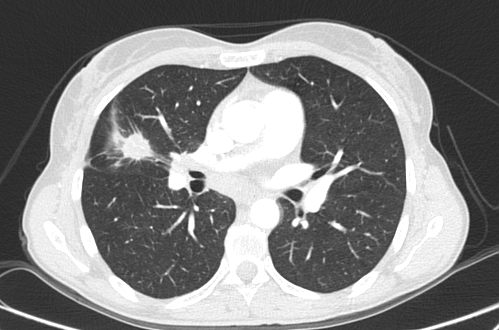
CT of the lungs, axial image, lung window (level -550, width 1400 HU).
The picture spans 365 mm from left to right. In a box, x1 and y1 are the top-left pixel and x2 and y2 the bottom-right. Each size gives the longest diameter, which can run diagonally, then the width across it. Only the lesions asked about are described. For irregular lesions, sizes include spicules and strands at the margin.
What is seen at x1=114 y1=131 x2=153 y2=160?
Solid mass in the mid zone of the right lung, away from the chest wall, about 33 x 22 mm.